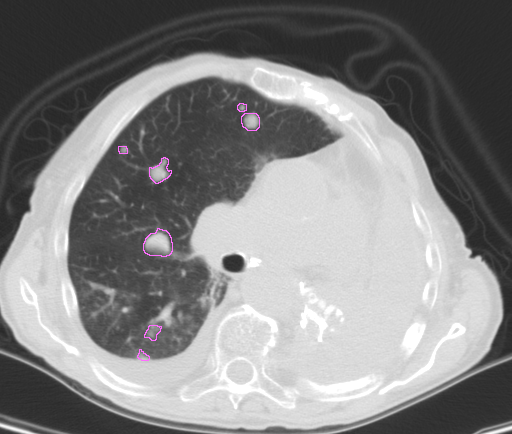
CT of the chest without contrast, axial slice, lung window.
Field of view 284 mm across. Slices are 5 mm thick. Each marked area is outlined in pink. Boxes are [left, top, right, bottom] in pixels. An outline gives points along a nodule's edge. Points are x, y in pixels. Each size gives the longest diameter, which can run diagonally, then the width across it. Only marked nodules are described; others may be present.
- Findings: At least seven nodules are seen on this slice. (1) 5 mm nodule in the right lung, anteriorly, subpleural, within [119, 147, 126, 152]. (2) Nodule, 7 x 4 mm, in the right lung, posterior, abutting the pleura, within [138, 350, 148, 359]. (3) 10 x 8 mm lesion in the right lung, posteriorly, outline 150,326 145,336 149,336 154,339 155,334 160,327. (4) Solid nodule, 16 x 15 mm, in the right lung, surrounded by aerated lung, outline 158,229 155,234 151,234 146,239 144,249 150,254 165,255 171,250 170,238 165,231. (5) Cluster of touching nodules or irregular nodule, 14 x 12 mm, in the right lung, surrounded by aerated lung, outline 164,158 159,166 153,169 150,168 150,175 156,182 166,177 170,172 165,168 167,160. (6) Nodule, 4 mm, anterior, subpleural, within [238, 104, 245, 110]. (7) Nodule, 10 x 9 mm, anteriorly, outline 245,114 242,117 243,125 248,129 255,129 258,126 257,116 255,114.